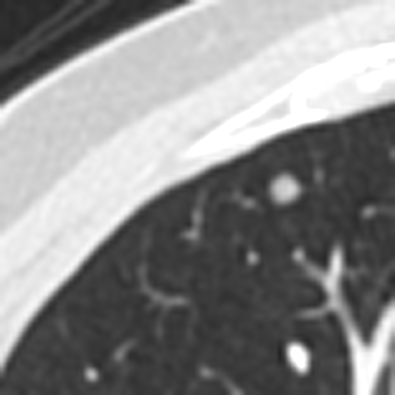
Thoracic CT, enlarged axial image, lung window settings.
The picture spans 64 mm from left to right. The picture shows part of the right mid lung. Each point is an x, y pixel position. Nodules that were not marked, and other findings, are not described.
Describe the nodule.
This slice shows a lung nodule of about 6 mm in the right mid lung, close to the pleura.
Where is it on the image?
It lies at (283, 192).